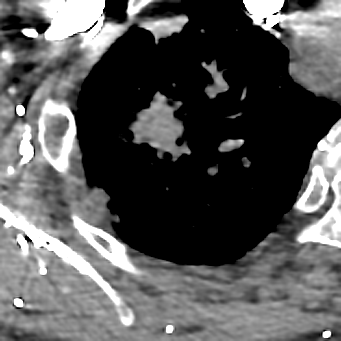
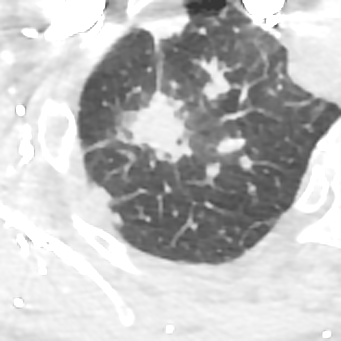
CT of the chest, magnified transverse slice, shown in a soft-tissue window and a lung window.
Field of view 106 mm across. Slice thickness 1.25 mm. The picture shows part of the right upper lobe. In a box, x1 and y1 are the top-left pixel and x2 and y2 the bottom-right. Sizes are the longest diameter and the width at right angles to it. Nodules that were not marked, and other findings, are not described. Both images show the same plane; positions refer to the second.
This slice shows two pulmonary nodules. (1) Solid lung nodule, 23 by 21 mm, in the right upper lobe, within x1=124 y1=91 x2=190 y2=160. (2) 16 by 11 mm solid lung nodule in the right lung, within x1=137 y1=2 x2=188 y2=36.